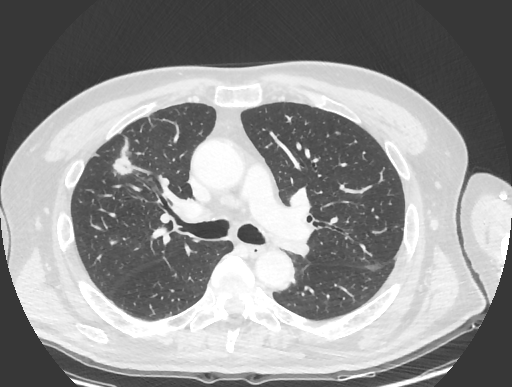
CT of the lungs, transverse slice, lung window.
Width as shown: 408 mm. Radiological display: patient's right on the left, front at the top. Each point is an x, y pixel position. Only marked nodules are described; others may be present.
A solid nodule is seen in the right lung, anteriorly; it measures about 17 by 15 mm on this slice. It is larger on the slices below. Position: (123, 166).